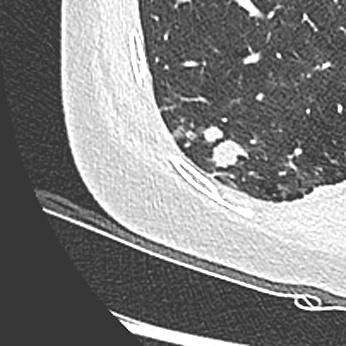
CT of the lungs, magnified axial slice, lung window settings.
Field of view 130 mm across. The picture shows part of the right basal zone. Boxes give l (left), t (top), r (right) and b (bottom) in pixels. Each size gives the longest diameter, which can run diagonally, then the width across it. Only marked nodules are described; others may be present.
Findings: At least two nodules are seen on this slice. (1) 14 by 6 mm cluster of touching nodules or irregular nodule in the right basal lung, within l=187, t=127, r=223, b=141. (2) 14 by 11 mm solid nodule in the right basal zone, within l=212, t=140, r=249, b=168.
Summary: Multiple pulmonary nodules, up to 14 mm here.